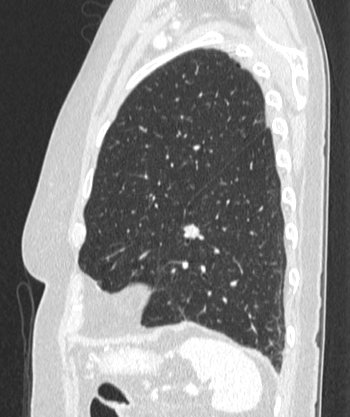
Thoracic CT with intravenous contrast, sagittal reformat, lung window.
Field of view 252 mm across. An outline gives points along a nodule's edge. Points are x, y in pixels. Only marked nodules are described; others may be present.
- Findings: Solid nodule in the lung, about 1.2 x 0.9 cm.
- Appearance: It is dense throughout, with no ground-glass part.
- Position: 187,224 184,227 185,233 188,234 190,237 197,237 199,235 198,228 194,225.